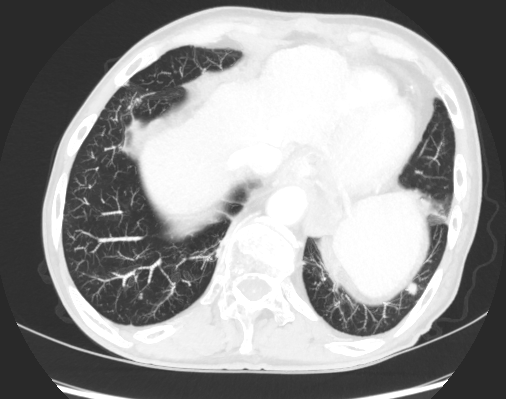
Chest CT with intravenous contrast, 9 mm axial MIP, lung window.
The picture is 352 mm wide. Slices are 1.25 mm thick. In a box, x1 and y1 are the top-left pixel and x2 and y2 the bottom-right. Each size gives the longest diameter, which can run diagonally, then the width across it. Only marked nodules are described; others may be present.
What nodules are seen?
At least two nodules are seen on this projection. (1) Irregular nodule or cluster of touching nodules, 8 x 5 mm, in the right lung, anteriorly, within x1=200 y1=67 x2=207 y2=77. (2) 10 x 9 mm solid pulmonary nodule in the left lung, posteriorly, within x1=405 y1=282 x2=418 y2=295.